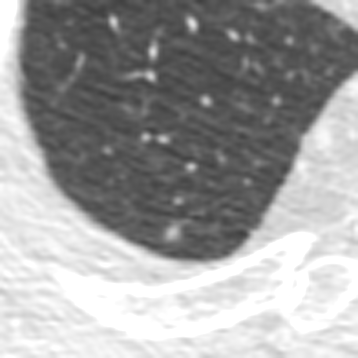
Thoracic CT, magnified axial image, lung window (level -600, width 1500 HU).
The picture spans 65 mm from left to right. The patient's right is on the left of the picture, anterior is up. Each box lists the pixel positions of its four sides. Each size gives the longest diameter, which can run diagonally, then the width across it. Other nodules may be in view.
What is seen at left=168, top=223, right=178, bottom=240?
Nodule, about 3 mm.